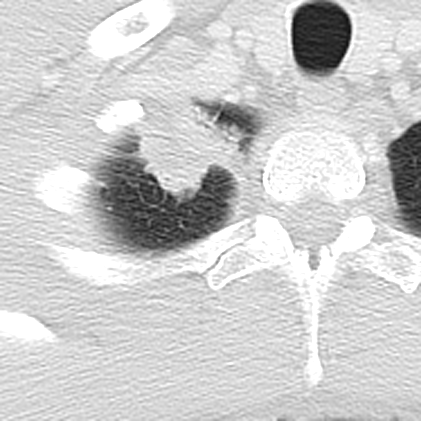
Thoracic CT, series of eight magnified axial images, cranial to caudal, lung window.
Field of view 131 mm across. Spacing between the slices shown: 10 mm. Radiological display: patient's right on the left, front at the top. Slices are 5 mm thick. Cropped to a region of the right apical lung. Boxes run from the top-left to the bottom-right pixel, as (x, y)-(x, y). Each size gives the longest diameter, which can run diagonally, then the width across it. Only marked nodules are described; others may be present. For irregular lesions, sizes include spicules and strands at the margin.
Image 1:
A solid lung mass is seen in the right apical lung; it measures about 3.6 x 2.9 cm on this slice. Position: (137, 108)-(250, 199).
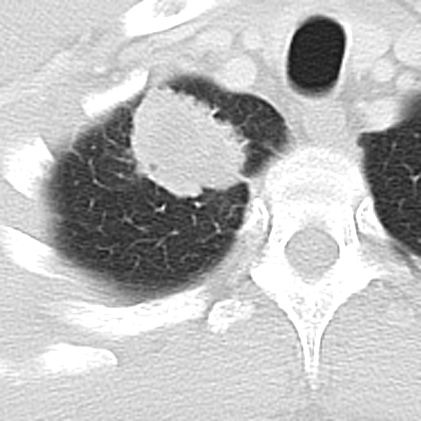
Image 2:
It measures about 4.1 x 3.4 cm on this slice. It is of uniform soft-tissue density and hides the vessels within it. Its bounding box is (131, 86)-(249, 199).
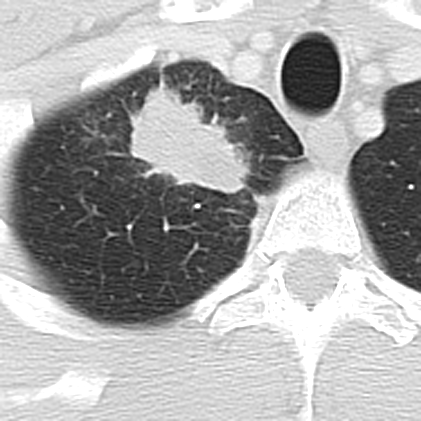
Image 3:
The lung mass measures about 4.4 x 3.1 cm here. It lies within (128, 83)-(251, 195).
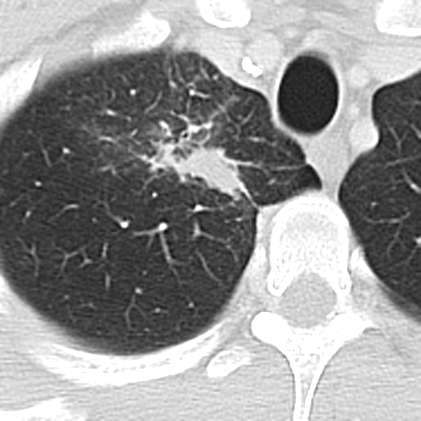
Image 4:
It measures about 3.1 x 1.7 cm on this slice. It lies within (160, 142)-(249, 199).
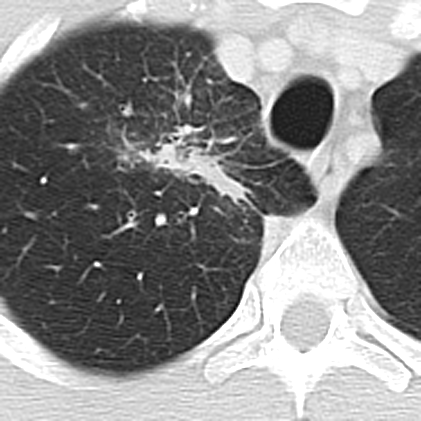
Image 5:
About 3.0 x 1.2 cm here. Position: (158, 149)-(244, 202).
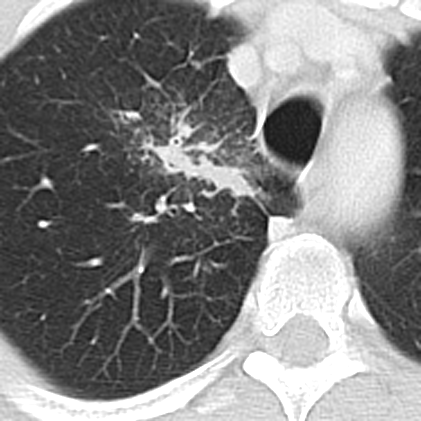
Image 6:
It measures about 2.9 x 0.9 cm on this slice. It lies within (171, 158)-(256, 197).
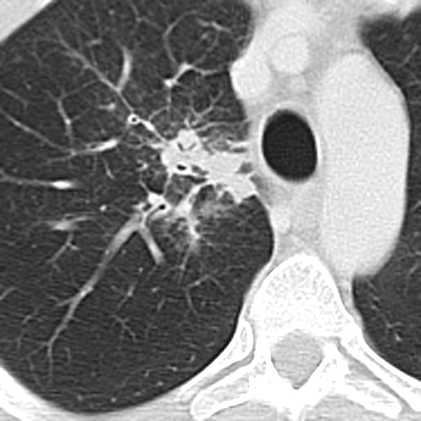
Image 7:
It measures about 2.6 x 1.4 cm on this slice. Position: (181, 151)-(256, 204).
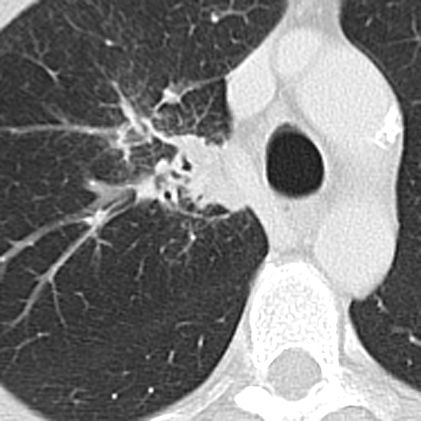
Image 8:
About 2.6 x 1.7 cm here. Location on the image: (187, 140)-(246, 213).
Conclusion: Solid lung mass in the right apical zone, up to 4.4 cm on these images.